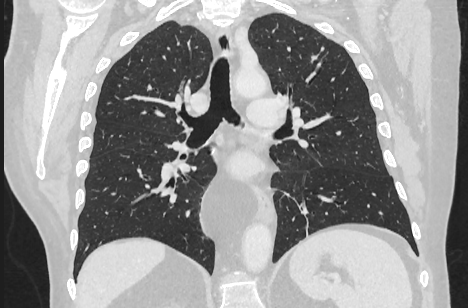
CT of the lungs with intravenous contrast, coronal reformat, lung window settings.
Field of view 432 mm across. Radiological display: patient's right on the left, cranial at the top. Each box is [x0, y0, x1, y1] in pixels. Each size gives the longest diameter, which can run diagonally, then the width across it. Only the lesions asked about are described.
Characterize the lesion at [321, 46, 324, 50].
Nodule in the left upper lobe, about 5 mm.
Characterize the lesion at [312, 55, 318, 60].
Solid nodule in the left upper lobe, about 6 mm.